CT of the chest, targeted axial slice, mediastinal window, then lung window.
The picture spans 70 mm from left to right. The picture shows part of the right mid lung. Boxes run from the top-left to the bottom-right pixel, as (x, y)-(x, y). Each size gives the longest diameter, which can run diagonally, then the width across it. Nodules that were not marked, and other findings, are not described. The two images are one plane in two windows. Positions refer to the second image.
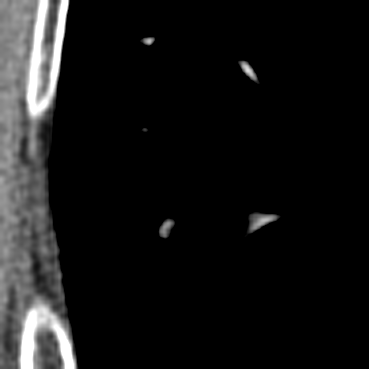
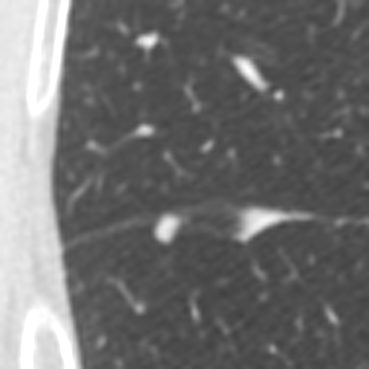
{"findings": "This slice shows a nodule of about 0.7 x 0.5 cm in the right mid lung, surrounded by aerated lung.", "position": "(153, 212)-(183, 246).", "impression": "Right mid zone: nodule, 0.7 cm."}